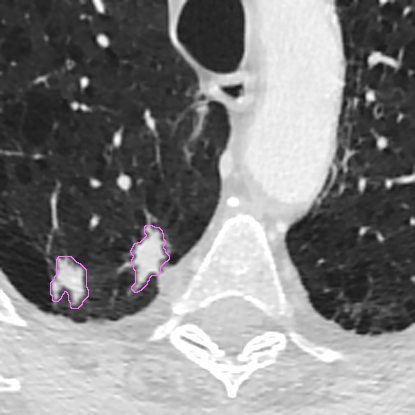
Thoracic CT, targeted axial slice, lung window.
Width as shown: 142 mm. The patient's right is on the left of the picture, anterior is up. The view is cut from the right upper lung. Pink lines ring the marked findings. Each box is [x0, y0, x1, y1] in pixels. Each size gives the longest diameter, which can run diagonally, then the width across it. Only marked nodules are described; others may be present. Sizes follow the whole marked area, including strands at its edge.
On this image: At least two nodules are seen on this slice. (1) Cluster of touching nodules or irregular nodule, 18 by 13 mm, in the right lung, peripheral, within [52, 258, 86, 306]. (2) 22 by 12 mm irregular nodule or cluster of touching nodules in the upper zone of the right lung, within [132, 227, 167, 290].
Impression: Multiple pulmonary nodules, up to 22 mm here.